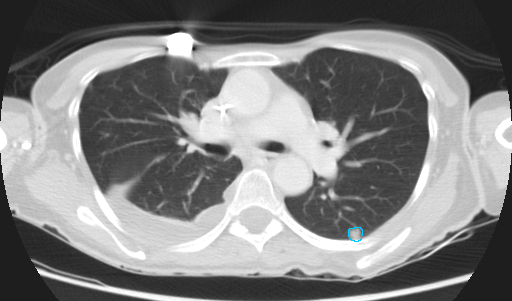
CT of the chest with intravenous contrast, axial slice, lung window (level -450, width 1500 HU).
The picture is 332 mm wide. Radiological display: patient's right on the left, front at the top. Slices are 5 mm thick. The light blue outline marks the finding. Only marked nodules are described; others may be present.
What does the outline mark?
Solid nodule in the left lung, posterior, abutting the pleura, about 0.9 x 0.9 cm.
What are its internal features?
It is dense throughout, with no ground-glass part.